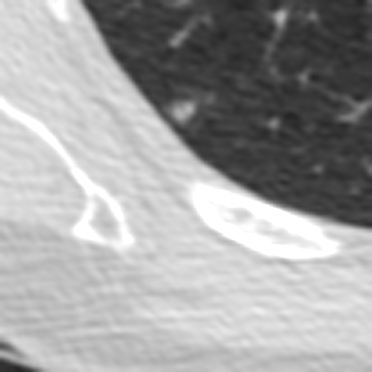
CT of the chest, targeted axial image, lung window.
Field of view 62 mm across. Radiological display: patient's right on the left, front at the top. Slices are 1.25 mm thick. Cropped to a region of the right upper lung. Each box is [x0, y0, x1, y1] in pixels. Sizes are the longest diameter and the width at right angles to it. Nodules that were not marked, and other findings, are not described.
FINDINGS: There is a pulmonary nodule in the right upper zone, measuring about 0.3 x 0.3 cm. It lies within [177, 105, 194, 122].